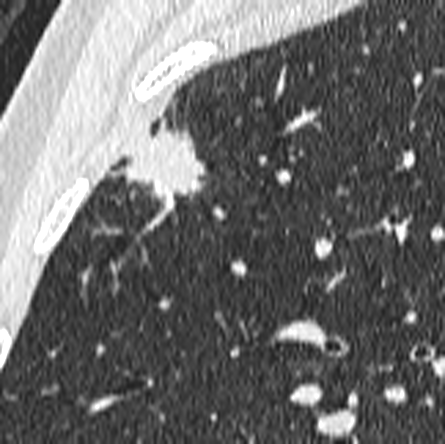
CT of the chest, targeted sagittal reconstruction, lung window (level -550, width 1400 HU).
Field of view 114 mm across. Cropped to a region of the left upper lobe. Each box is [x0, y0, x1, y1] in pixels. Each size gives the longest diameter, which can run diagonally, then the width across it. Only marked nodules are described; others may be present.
Description: A solid nodule is seen in the left upper lobe; it measures about 2.2 x 1.9 cm on this plane. Its bounding box is [125, 127, 207, 199].
Conclusion: Solid nodule in the left upper lobe, 2.2 cm.